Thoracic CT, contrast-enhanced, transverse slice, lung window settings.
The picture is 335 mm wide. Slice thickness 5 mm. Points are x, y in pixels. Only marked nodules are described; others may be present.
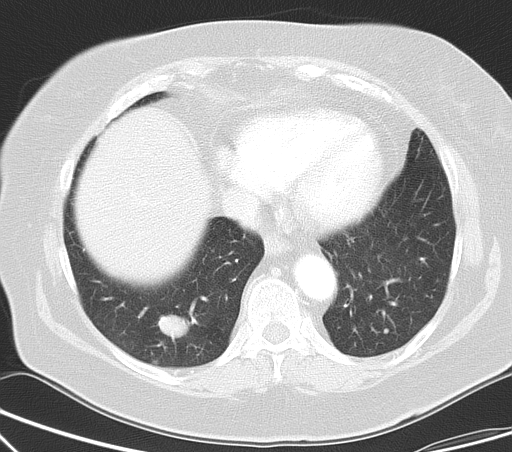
Description: This slice shows two pulmonary nodules. (1) 21 by 16 mm solid nodule in the right lower lobe, posterior, away from the chest wall, at (172, 326). (2) Nodule, 4 mm, in the left lower lung, posterior, at (387, 330).
Impression: Multiple pulmonary nodules in both lungs, up to 21 mm here.